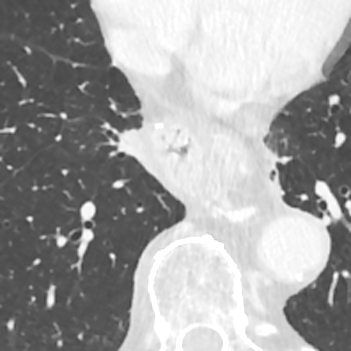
CT of the chest, enlarged axial image, lung window.
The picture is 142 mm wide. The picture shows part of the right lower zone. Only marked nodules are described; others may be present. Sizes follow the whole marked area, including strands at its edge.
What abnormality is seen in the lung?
This slice shows an irregular nodule or cluster of touching nodules of about 22 x 13 mm in the lower zone of the right lung. It is larger on the slices below.